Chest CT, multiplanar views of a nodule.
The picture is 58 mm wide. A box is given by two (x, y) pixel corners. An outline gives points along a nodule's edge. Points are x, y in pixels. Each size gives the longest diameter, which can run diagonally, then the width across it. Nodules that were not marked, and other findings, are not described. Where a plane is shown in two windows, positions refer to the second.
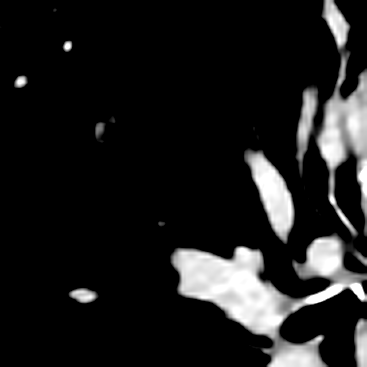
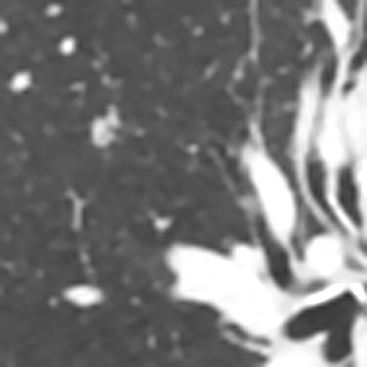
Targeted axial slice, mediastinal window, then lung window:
Nodule in the lung, surrounded by aerated lung, about 6 x 4 mm. Outline: (119, 110) (94, 126) (95, 147) (107, 147) (116, 138).
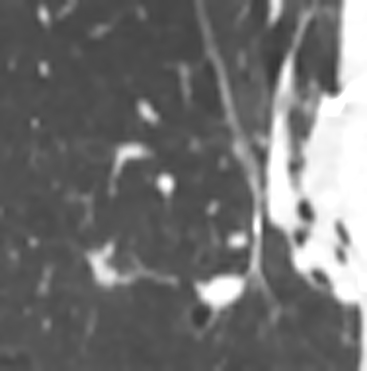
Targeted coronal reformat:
The nodule measures about 6 x 4 mm here. It lies within (93, 252)-(117, 282).
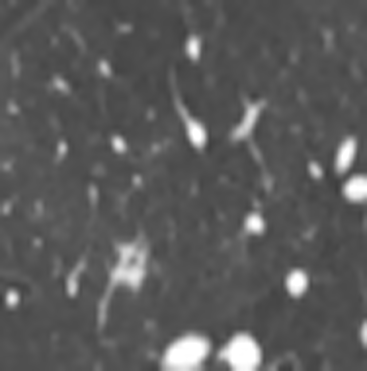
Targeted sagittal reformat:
About 6 mm here. Location on the image: (119, 252)-(148, 282).
IMPRESSION: Nodule in the lung. It is 6 x 4 mm at its widest and spans 5 mm craniocaudally.